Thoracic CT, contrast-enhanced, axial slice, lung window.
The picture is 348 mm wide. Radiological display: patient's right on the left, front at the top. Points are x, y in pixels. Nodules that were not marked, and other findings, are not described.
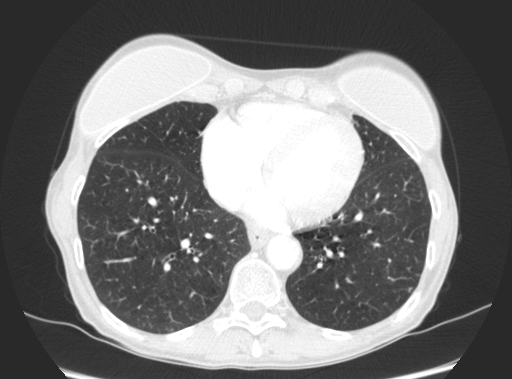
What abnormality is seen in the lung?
This slice shows a nodule of about 0.5 x 0.3 cm in the left lower lung, posterior, in contact with the chest wall pleura.
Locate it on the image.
It lies at (410, 289).